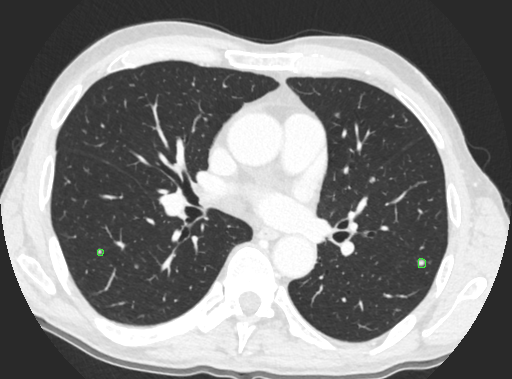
Chest CT, contrast-enhanced, axial image through the mid lungs, lung window settings.
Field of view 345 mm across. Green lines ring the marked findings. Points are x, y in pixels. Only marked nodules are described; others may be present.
{"findings": "This slice shows two pulmonary nodules. (1) Nodule, 4 mm, in the right mid zone, posteriorly, surrounded by aerated lung, at (100, 252). (2) Solid nodule, 5 mm, in the left mid lung, at (421, 262).", "impression": "Two pulmonary nodules, one in each lung, the largest 5 mm on this slice."}